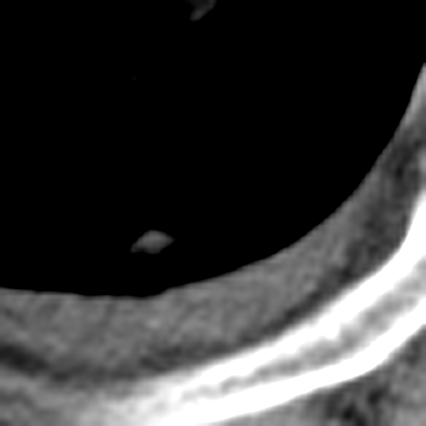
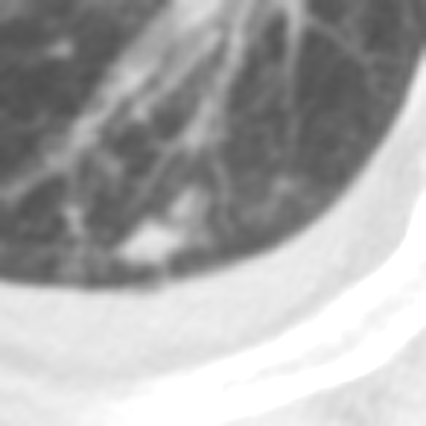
CT of the lungs, magnified axial slice, mediastinal window, then lung window.
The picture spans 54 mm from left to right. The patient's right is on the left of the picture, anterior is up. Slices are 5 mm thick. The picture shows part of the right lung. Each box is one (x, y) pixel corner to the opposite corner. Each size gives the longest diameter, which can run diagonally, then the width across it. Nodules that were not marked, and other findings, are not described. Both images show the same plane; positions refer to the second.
Findings: A solid lung nodule is seen in the right lung; it measures about 0.9 x 0.6 cm on this slice. Location on the image: (119, 222) to (183, 267).
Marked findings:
0.9 cm solid lung nodule in the right lung.